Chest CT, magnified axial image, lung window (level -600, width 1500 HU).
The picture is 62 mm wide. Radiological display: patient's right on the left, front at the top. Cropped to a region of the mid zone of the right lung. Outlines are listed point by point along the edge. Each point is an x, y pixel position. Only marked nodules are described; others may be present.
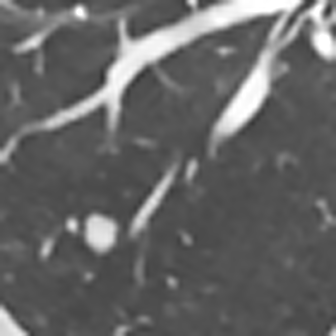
Description: This slice shows a solid nodule of about 7 mm in the mid zone of the right lung. Outline: 90,216 87,242 92,252 103,253 118,243 119,229 102,216.